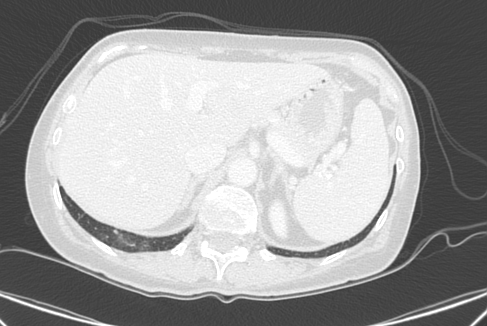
CT of the lungs, axial image, lung window settings.
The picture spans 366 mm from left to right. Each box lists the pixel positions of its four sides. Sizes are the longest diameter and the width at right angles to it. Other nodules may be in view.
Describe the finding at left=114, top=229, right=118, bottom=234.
Nodule in the right basal lung, about 5 x 3 mm.